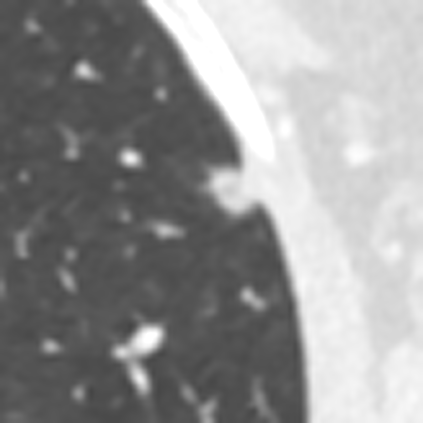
CT of the lungs, series of three magnified axial images, cranial to caudal, lung window.
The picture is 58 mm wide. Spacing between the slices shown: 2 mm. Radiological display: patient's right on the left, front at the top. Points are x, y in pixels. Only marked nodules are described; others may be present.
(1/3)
There is a solid nodule in the lung, measuring about 8 x 6 mm. It lies at (239, 197).
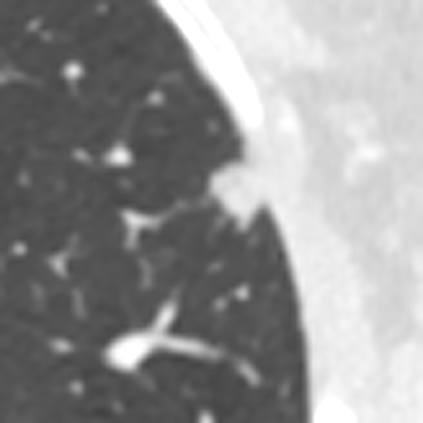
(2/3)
There is a solid nodule in the lung, measuring about 7 mm. It is dense throughout, with no ground-glass part. Location on the image: (247, 195).
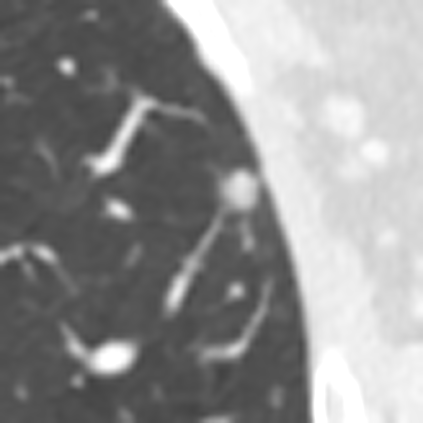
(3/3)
There is a solid nodule in the lung, measuring about 6 mm. Location on the image: (244, 186).
Conclusion: Solid nodule in the lung, up to 8 mm on these images.